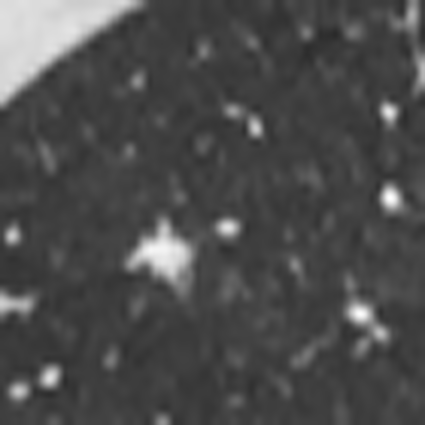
Thoracic CT, enlarged sagittal reformat, lung window.
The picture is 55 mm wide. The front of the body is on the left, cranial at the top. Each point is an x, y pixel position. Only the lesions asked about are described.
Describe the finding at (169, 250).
Solid nodule, about 7 by 5 mm. It is dense throughout, with no ground-glass part.